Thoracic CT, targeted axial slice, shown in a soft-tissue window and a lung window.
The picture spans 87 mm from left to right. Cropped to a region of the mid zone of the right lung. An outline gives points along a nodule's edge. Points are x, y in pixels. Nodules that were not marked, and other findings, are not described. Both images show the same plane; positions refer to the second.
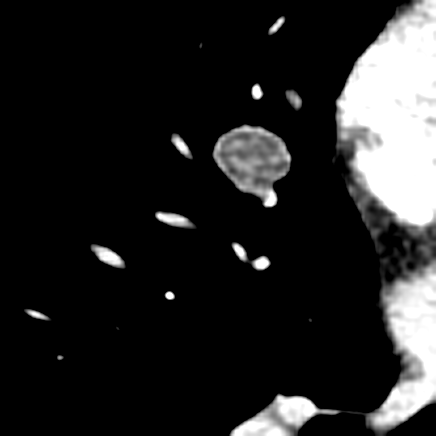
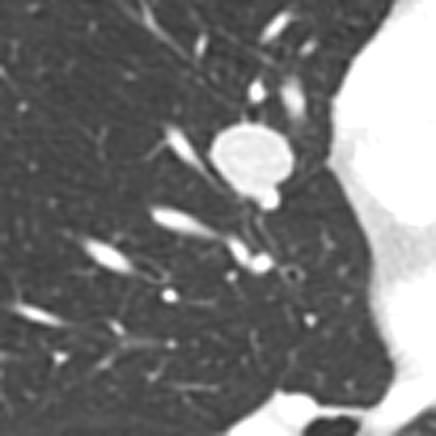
There is a solid lung nodule in the right mid zone, surrounded by aerated lung, measuring about 17 by 14 mm. On the soft-tissue window it remains visible, about 30 HU. Its edge follows 239,123 216,138 212,162 242,193 263,198 290,176 291,146 255,123.